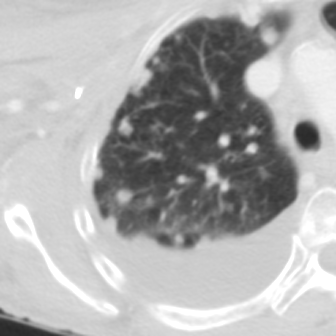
Chest CT, five magnified axial slices from top to bottom, lung window (level -450, width 1500 HU).
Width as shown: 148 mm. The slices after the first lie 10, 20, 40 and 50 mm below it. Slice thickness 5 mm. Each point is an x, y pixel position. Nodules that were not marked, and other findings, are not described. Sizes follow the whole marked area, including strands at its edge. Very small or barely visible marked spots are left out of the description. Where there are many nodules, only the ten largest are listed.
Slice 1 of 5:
There are 11 pulmonary nodules on this slice. (1) 11 by 5 mm nodule, at (99, 173). (2) Nodule, 8 by 4 mm, in contact with the chest wall pleura, at (110, 219). (3) 8 mm nodule, at (124, 195). (4) 11 by 6 mm lesion, at (126, 129). (5) Nodule, 14 by 6 mm, in contact with the chest wall pleura, at (137, 91). (6) Nodule, 19 by 8 mm, against the costal pleura, at (140, 237). (7) Nodule, 4 mm, at (178, 39). (8) Nodule, 6 mm, abutting the pleura, at (180, 239). (9) Nodule, 10 by 6 mm, at (250, 21). (10) 11 by 8 mm nodule, at (269, 37).
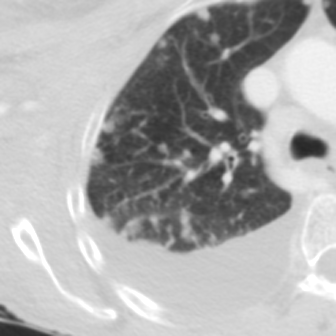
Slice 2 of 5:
This slice shows many nodules. (1) 10 by 6 mm nodule, against the costal pleura, at (99, 159). (2) 7 by 5 mm nodule, in contact with the chest wall pleura, at (109, 219). (3) Lesion, 14 by 8 mm, at (132, 228). (4) Nodule, 7 by 5 mm, close to the pleura, at (156, 220). (5) 6 by 4 mm nodule, away from the chest wall, at (162, 148). (6) 6 by 4 mm nodule, close to the pleura, at (164, 45). (7) Irregular nodule or cluster of touching nodules, 10 by 6 mm, in contact with the chest wall pleura, at (171, 240). (8) 17 by 10 mm nodule, at (188, 235). (9) Nodule, 8 mm, against the costal pleura, at (204, 14). (10) 8 by 4 mm cluster of touching nodules or irregular nodule, subpleural, at (232, 221).
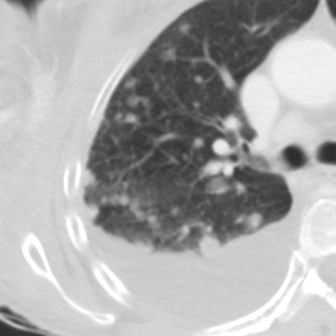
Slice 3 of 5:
At least 11 nodules are seen on this slice. (1) 7 mm nodule, in contact with the chest wall pleura, at (93, 210). (2) 29 by 10 mm cluster of touching nodules or irregular nodule, at (114, 201). (3) Cluster of touching nodules or irregular nodule, 16 by 11 mm, at (133, 100). (4) 7 mm nodule, peripheral, at (170, 55). (5) Nodule, 6 mm, at (185, 29). (6) Nodule, 5 mm, away from the chest wall, at (198, 80). (7) Nodule, 5 mm, surrounded by aerated lung, at (199, 142). (8) Nodule, 10 by 7 mm, at (207, 244). (9) Nodule, 12 by 9 mm, away from the chest wall, at (218, 184). (10) Nodule, 12 by 8 mm, at (250, 222).
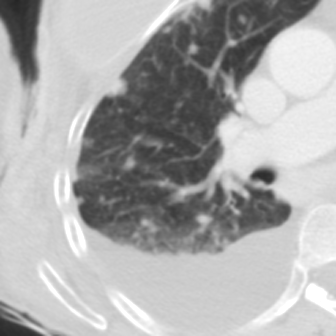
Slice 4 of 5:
At least ten nodules are seen on this slice. (1) 4 mm nodule, against the costal pleura, at (81, 199). (2) 4 by 2 mm nodule, close to the pleura, at (101, 198). (3) Lesion, 12 by 8 mm, at (119, 88). (4) 8 by 6 mm nodule, surrounded by aerated lung, at (131, 164). (5) Irregular nodule or cluster of touching nodules, 12 by 4 mm, in contact with the chest wall pleura, at (151, 241). (6) Nodule, 8 by 5 mm, abutting the pleura, at (150, 225). (7) Nodule, 6 by 4 mm, at (168, 28). (8) 8 by 5 mm nodule, at (184, 16). (9) Nodule, 7 by 5 mm, at (193, 51). (10) 5 mm nodule, at (243, 21).
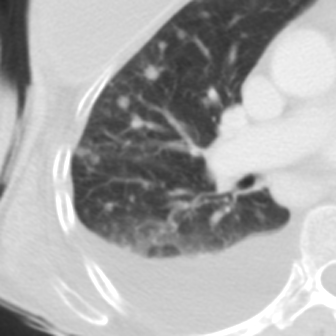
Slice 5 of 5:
This slice shows at least ten nodules. (1) Cluster of touching nodules or irregular nodule, 12 by 10 mm, at (94, 160). (2) Nodule, 5 mm, close to the pleura, at (110, 208). (3) 8 by 4 mm nodule, close to the pleura, at (123, 102). (4) Nodule, 3 mm, surrounded by aerated lung, at (133, 199). (5) 10 by 6 mm irregular nodule or cluster of touching nodules, away from the chest wall, at (136, 123). (6) 4 by 2 mm nodule, surrounded by aerated lung, at (147, 185). (7) 7 mm nodule, subpleural, at (150, 73). (8) Nodule, 4 mm, peripheral, at (163, 44). (9) Nodule, 5 mm, close to the pleura, at (181, 34). (10) Nodule, 5 by 3 mm, peripheral, at (205, 15).
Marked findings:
Multiple pulmonary nodules.